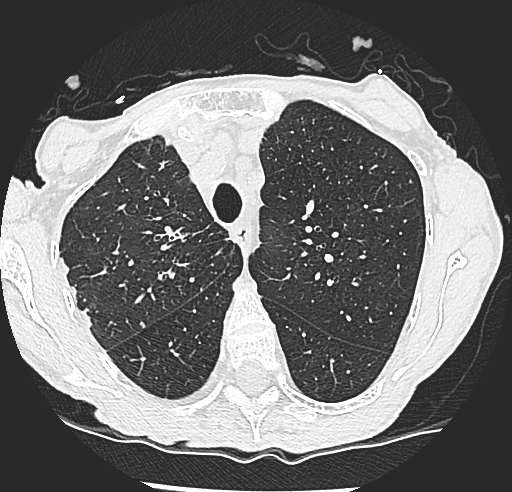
CT of the lungs, an overview slice, then enlarged views.
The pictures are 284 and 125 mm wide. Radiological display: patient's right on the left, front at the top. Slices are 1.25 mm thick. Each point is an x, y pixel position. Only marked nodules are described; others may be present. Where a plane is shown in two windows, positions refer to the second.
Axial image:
This slice shows at least three nodules. (1) Irregular nodule or cluster of touching nodules, 1.1 x 0.4 cm, in the right lung, in contact with the chest wall pleura, at (66, 269). (2) 1.1 x 0.3 cm solid lesion in the right lung, abutting the pleura, at (74, 291). (3) 1.0 x 0.4 cm cluster of touching nodules or irregular nodule in the right lung, in contact with the chest wall pleura, at (84, 312).
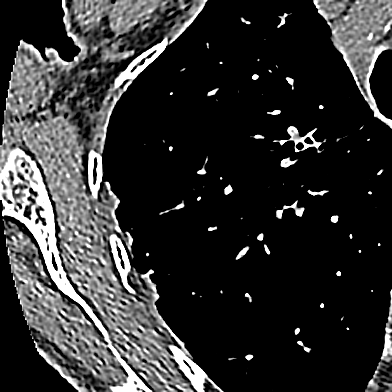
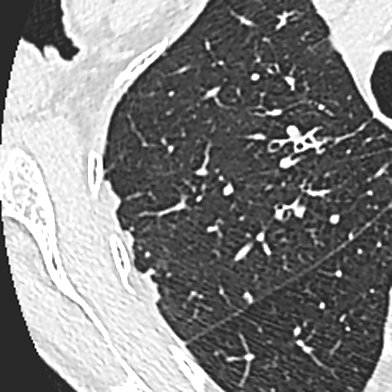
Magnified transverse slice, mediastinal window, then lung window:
At least three nodules are seen on this slice. (1) Solid lesion, 1.1 x 0.4 cm, abutting the pleura, at (115, 200). (2) 1.0 x 0.4 cm solid lesion, in contact with the chest wall pleura, at (129, 238). (3) Cluster of touching nodules or irregular nodule, 1.0 x 0.4 cm, abutting the pleura, at (147, 276).
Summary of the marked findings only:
These slices show multiple nodules in the right lung.